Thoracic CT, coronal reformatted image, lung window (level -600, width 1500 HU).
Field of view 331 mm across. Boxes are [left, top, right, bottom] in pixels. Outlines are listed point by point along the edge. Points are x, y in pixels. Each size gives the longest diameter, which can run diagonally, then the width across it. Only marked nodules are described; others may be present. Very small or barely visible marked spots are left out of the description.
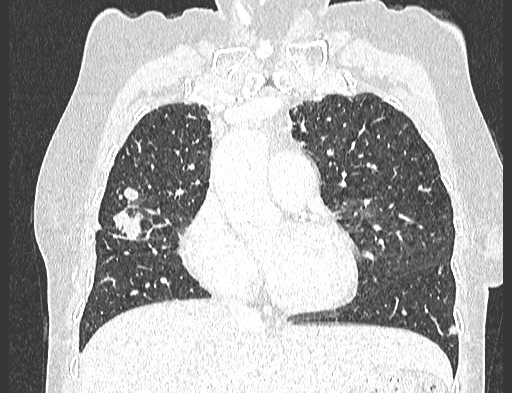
- Findings: This plane shows at least three nodules. (1) Solid nodule, 22 by 16 mm, in the right lung, outline 115,214 113,218 116,223 123,226 122,232 126,233 129,239 136,239 139,233 140,220 142,217 131,218 126,212 119,212. (2) 10 by 8 mm nodule in the right mid lung, within [124, 187, 137, 200]. (3) Nodule, 6 mm, in the left lower lung, within [449, 325, 456, 333].
- Impression: Multiple pulmonary nodules in both lungs, up to 22 mm here.